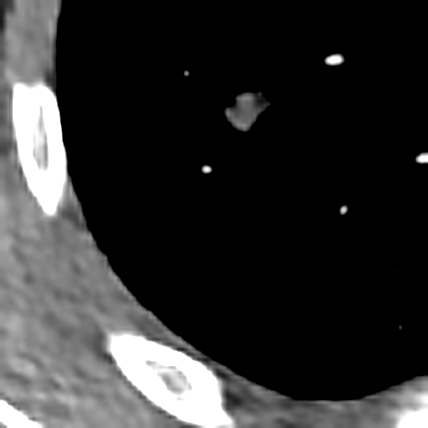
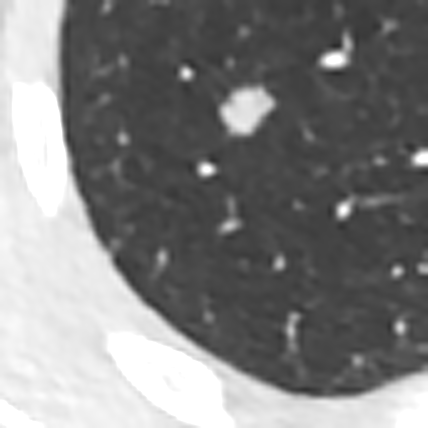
Thoracic CT, several views of one lung nodule.
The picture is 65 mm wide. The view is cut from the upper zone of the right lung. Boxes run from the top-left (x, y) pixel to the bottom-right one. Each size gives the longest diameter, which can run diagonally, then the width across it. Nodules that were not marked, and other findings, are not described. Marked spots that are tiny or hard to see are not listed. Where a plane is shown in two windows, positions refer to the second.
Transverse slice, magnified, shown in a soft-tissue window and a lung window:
Lung nodule in the right upper lung, surrounded by aerated lung, about 11 x 8 mm. Its bounding box is (219, 85) to (283, 148).
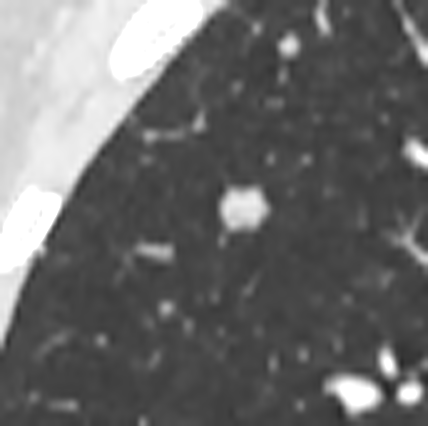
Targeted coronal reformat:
There are two pulmonary nodules on this plane. (1) Lung nodule, 9 x 7 mm, in the right upper zone, within (222, 188) to (279, 228). (2) 4 mm lung nodule in the right lung, within (282, 33) to (300, 56).
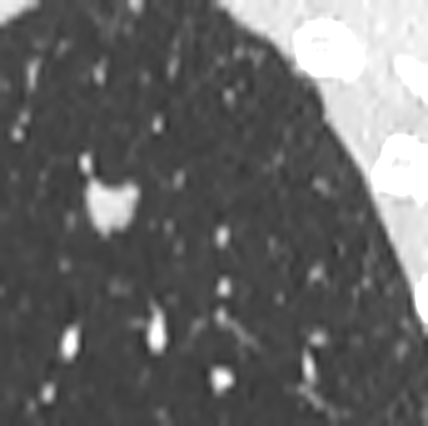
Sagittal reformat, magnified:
There is a lung nodule in the upper zone of the right lung, measuring about 9 mm. Location on the image: (87, 180) to (142, 228).
Conclusion: Multiple pulmonary nodules in the right lung.